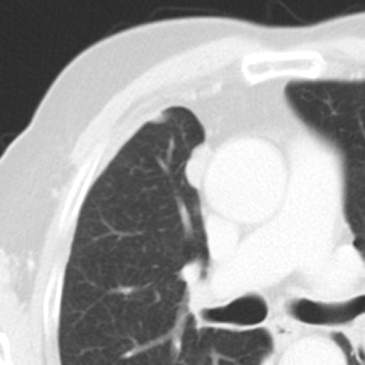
Thoracic CT, series of seven enlarged axial images, cranial to caudal, lung window settings.
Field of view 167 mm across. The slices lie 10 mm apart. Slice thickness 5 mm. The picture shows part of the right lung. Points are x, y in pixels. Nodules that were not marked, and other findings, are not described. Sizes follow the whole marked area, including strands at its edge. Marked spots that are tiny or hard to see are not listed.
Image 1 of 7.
A lesion is seen in the right lung; it measures about 2.1 x 1.0 cm on this slice.
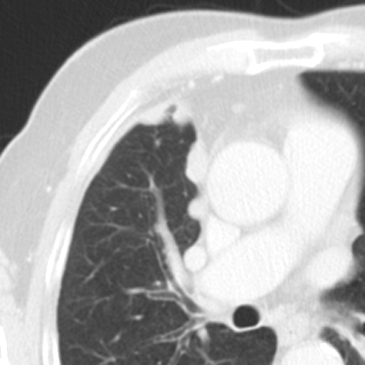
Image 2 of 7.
At least two lesions are seen on this slice. (1) Irregular nodule or cluster of touching nodules, 2.4 x 1.1 cm, in the right lung, at (155, 116). (2) 3.8 x 1.2 cm band-like opacity in the right lung, at (195, 164).
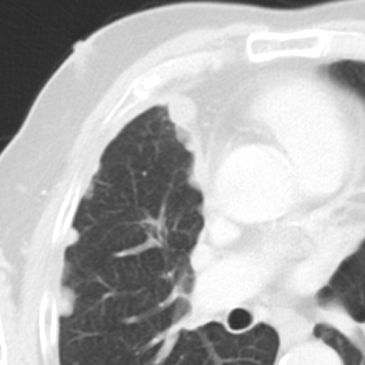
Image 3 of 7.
At least two lesions are seen on this slice. (1) 0.9 x 0.4 cm nodule in the right lung, in contact with the chest wall pleura, at (74, 238). (2) Band-like opacity, 5.7 x 1.5 cm, in the right lung, at (182, 111).
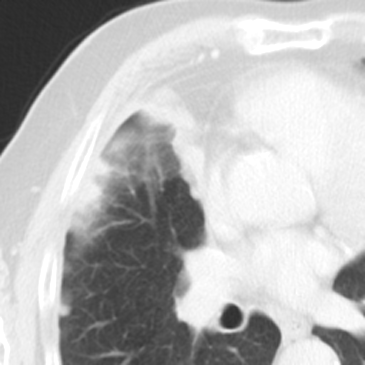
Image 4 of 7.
This slice shows at least two lesions. (1) Elongated, band-like lesion, 5.8 x 1.8 cm, in the right lung, at (95, 197). (2) Irregular mass or group of merging nodules, 5.6 x 2.4 cm, in the right lung, at (164, 111).
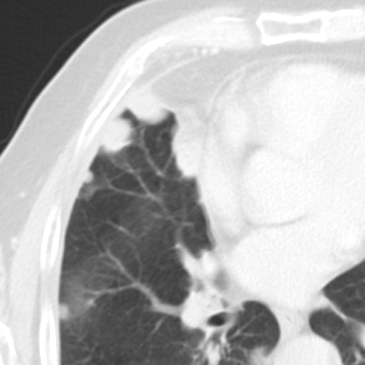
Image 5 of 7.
At least three lesions are seen on this slice. (1) Lesion, 1.9 x 1.4 cm, in the right lung, at (119, 135). (2) 2.0 x 1.2 cm lesion in the right lung, at (148, 111). (3) Lesion, 3.1 x 2.0 cm, in the right lung, at (190, 143).
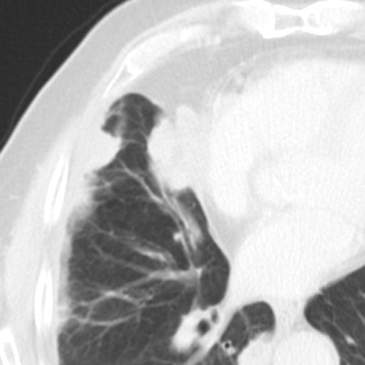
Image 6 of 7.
At least two lesions are seen on this slice. (1) Band-like opacity, 9.6 x 1.6 cm, in the right lung, at (106, 146). (2) 3.5 x 1.5 cm lesion in the right lung, at (167, 164).
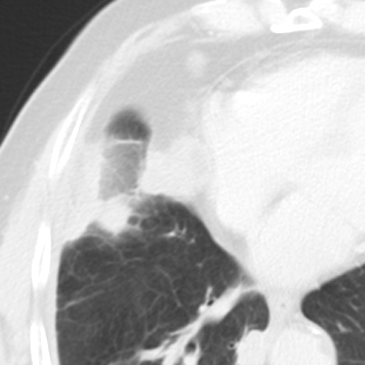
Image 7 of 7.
A group of merging nodules or irregular mass is seen in the right lung; it measures about 7.4 x 4.8 cm on this slice.
Impression: Multiple pulmonary lesions in the right lung.